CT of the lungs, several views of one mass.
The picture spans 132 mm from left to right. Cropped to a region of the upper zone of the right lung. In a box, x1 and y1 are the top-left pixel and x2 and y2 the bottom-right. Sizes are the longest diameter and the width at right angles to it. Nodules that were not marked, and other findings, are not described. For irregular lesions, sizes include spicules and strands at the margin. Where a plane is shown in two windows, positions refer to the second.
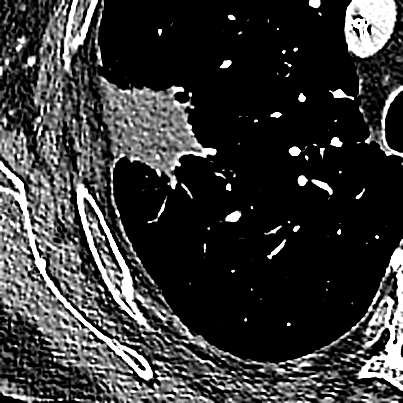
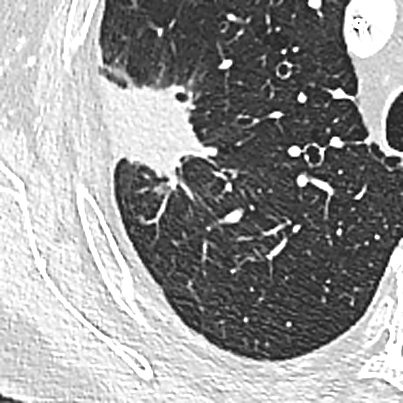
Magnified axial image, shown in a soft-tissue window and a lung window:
Lobulated or irregular solid mass in the upper zone of the right lung, against the costal pleura, about 45 x 32 mm. On the soft-tissue window it remains visible, about 50 HU. Location on the image: x1=99 y1=69 x2=205 y2=193.
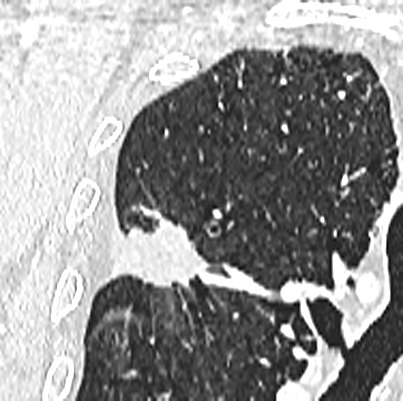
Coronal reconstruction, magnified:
At this level it is about 35 x 22 mm. Location on the image: x1=106 y1=222 x2=209 y2=285.
Summary: Solid mass in the upper zone of the right lung. It has a volume of about 11 mL and a craniocaudal extent of 25 mm. A lung mass over 3 cm is treated as cancer until proven otherwise and usually needs PET/CT and tissue sampling.